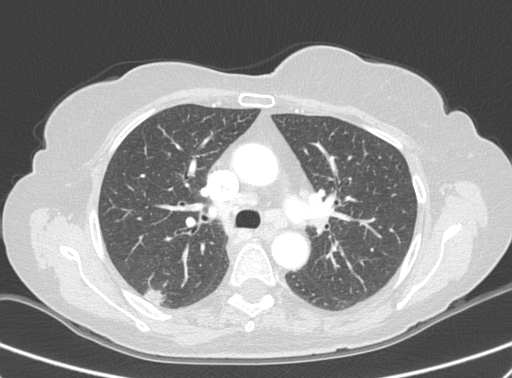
CT of the lungs, contrast-enhanced, transverse slice, lung window settings.
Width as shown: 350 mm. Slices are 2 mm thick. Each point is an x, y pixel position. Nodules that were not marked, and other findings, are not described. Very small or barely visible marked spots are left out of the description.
Findings: This slice shows a solid nodule of about 1.3 x 1.0 cm in the right lung, posterior. Location on the image: (153, 297).